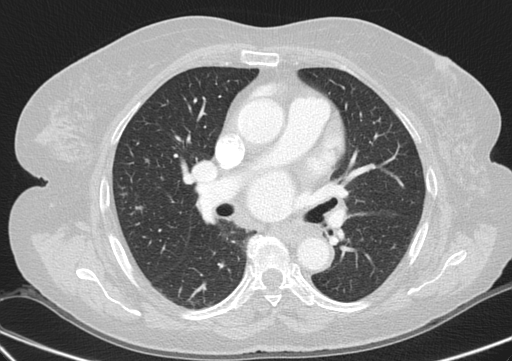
CT of the lungs, seven axial slices from top to bottom, lung window settings.
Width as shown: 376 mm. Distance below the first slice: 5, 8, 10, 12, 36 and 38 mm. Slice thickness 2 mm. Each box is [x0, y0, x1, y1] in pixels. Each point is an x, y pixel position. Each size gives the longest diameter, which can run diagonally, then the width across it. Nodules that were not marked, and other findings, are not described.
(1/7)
A nodule is seen in the right mid lung, away from the chest wall; it measures about 4 mm on this slice. Position: (141, 208).
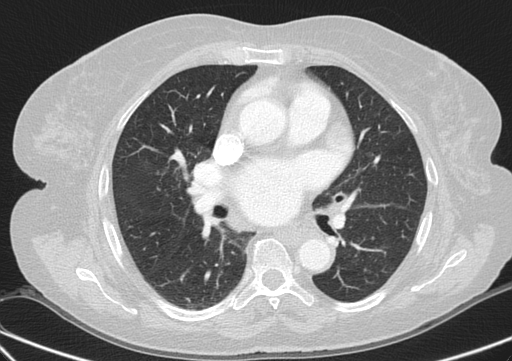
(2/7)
Nodule in the left mid lung, posteriorly, surrounded by aerated lung, about 4 mm. Location on the image: (373, 238).
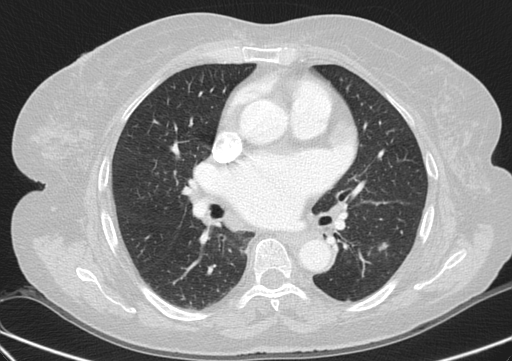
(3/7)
There is a solid nodule in the left mid lung, posteriorly, measuring about 8 by 5 mm. Its bounding box is [379, 242, 387, 251].
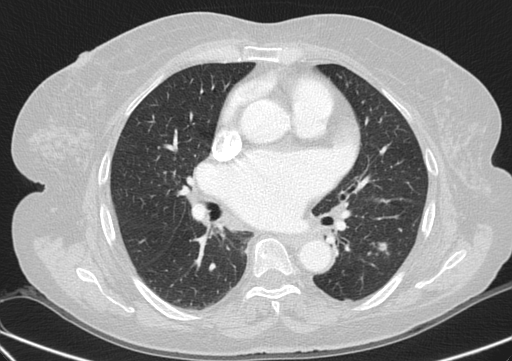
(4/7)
Two nodules are seen on this slice. (1) 3 mm nodule in the mid zone of the left lung, posterior, away from the chest wall, at (376, 254). (2) Solid nodule, 8 mm, in the mid zone of the left lung, posterior, within [378, 243, 387, 252].
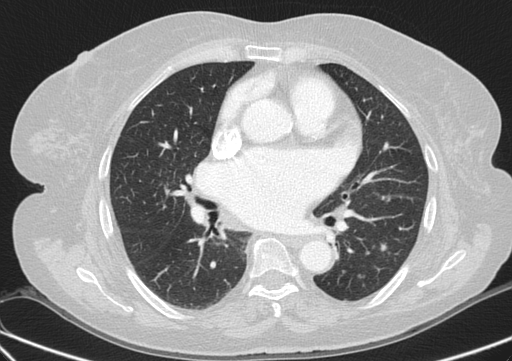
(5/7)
Solid nodule in the left mid lung, posteriorly, about 6 mm. Position: [381, 244, 387, 251].
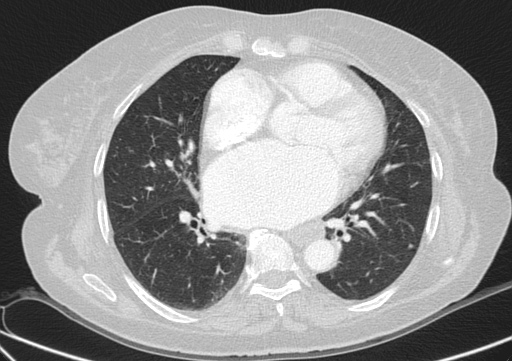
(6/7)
A nodule is seen in the lower zone of the left lung, posterior, subpleural; it measures about 4 mm on this slice. Position: (411, 246).
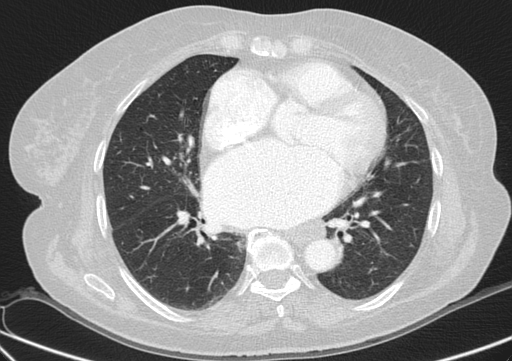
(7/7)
This slice shows a nodule of about 3 mm in the lower zone of the left lung, posterior. It is larger on the slices above. It lies at (411, 245).
IMPRESSION: These slices show multiple nodules in both lungs.